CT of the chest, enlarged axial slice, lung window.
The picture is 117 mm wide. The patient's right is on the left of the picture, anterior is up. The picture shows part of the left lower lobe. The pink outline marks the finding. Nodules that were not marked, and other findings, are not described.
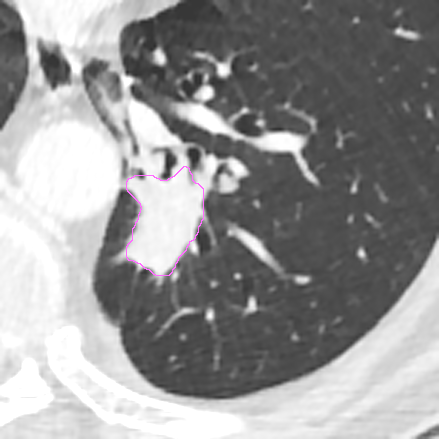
This slice shows a solid mass of about 29 by 22 mm in the left lower lobe.